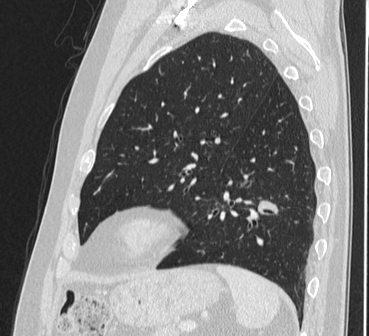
Chest CT, sagittal reformatted image, lung window settings.
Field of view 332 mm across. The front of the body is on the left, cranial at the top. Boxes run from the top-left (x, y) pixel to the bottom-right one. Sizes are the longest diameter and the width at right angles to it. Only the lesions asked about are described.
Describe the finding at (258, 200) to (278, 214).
Solid nodule in the lower lobe, posterior, about 1.9 x 1.4 cm.